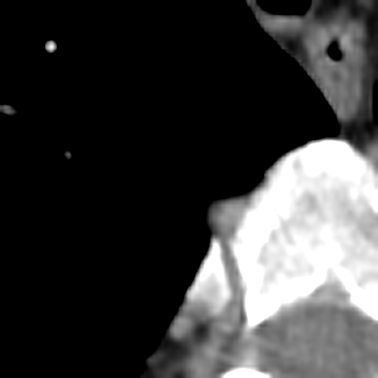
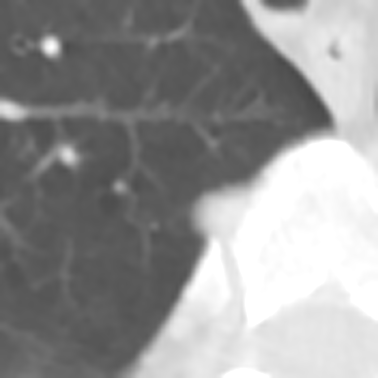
Thoracic CT, enlarged axial image, mediastinal window, then lung window.
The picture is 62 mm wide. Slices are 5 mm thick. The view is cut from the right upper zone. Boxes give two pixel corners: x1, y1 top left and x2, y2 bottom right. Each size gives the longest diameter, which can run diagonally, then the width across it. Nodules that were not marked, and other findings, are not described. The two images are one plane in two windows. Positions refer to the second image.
FINDINGS: Solid nodule in the right upper zone, about 1.0 x 0.5 cm. Position: x1=193 y1=189 x2=235 y2=239.
Impression: Right upper lung: solid nodule, 1.0 cm.